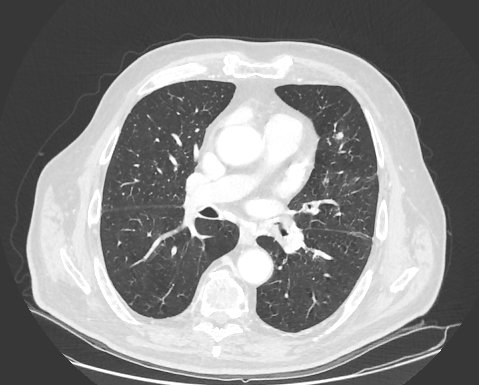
Chest CT, axial slice at the level of the middle lung zones, lung window (level -600, width 1500 HU).
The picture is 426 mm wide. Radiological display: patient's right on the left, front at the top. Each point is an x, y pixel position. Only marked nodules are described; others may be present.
{"findings": "This slice shows two pulmonary nodules. (1) 0.6 x 0.4 cm nodule in the left mid lung, at (316, 205). (2) Nodule, 0.8 x 0.6 cm, in the mid zone of the left lung, anterior, away from the chest wall, at (340, 136).", "impression": "Two pulmonary nodules in the left lung, the largest 0.8 cm on this slice."}